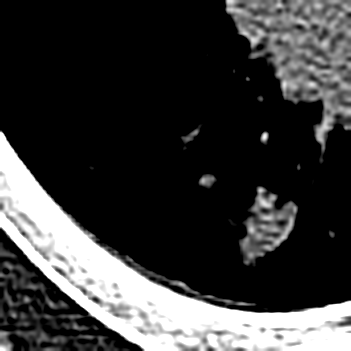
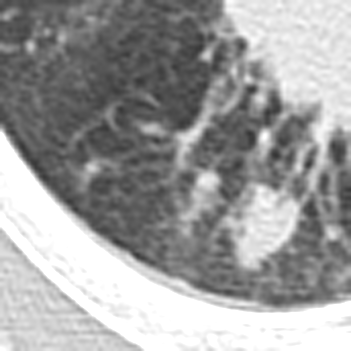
Thoracic CT, axial slice, magnified, mediastinal window, then lung window.
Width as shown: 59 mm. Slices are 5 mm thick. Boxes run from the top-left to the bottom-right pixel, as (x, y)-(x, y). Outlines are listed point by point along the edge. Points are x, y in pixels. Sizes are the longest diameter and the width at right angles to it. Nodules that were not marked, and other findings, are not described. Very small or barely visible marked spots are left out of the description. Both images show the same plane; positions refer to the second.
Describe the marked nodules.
This slice shows at least three nodules. (1) 0.9 x 0.5 cm nodule, subpleural, outline (218, 172) (200, 178) (190, 219) (202, 219) (219, 206) (223, 177). (2) Solid nodule, 1.6 x 1.1 cm, close to the pleura, outline (299, 196) (279, 188) (255, 188) (226, 220) (229, 247) (243, 272) (263, 272) (284, 255) (301, 217). (3) 0.3 x 0.3 cm nodule, peripheral, within (327, 225)-(346, 244).